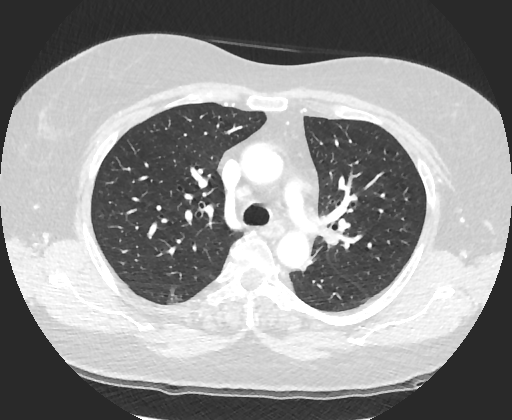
CT of the lungs, contrast-enhanced, transverse slice, lung window.
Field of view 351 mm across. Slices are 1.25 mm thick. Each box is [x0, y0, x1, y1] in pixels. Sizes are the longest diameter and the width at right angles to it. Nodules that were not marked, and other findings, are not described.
There is a solid nodule in the left upper lung, measuring about 12 x 9 mm. Its bounding box is [326, 228, 338, 245].